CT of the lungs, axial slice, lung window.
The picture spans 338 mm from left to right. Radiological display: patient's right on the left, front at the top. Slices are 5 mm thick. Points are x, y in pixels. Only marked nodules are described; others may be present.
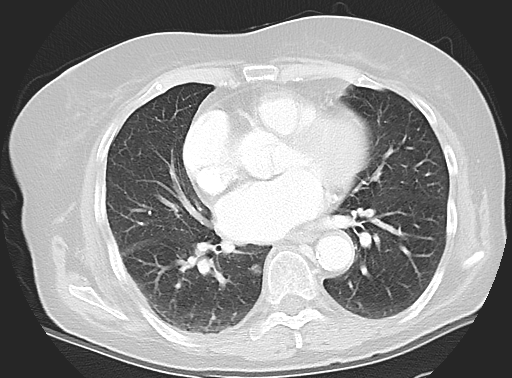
This slice shows a solid lung nodule of about 7 mm in the right lung, posterior. It lies at (256, 269).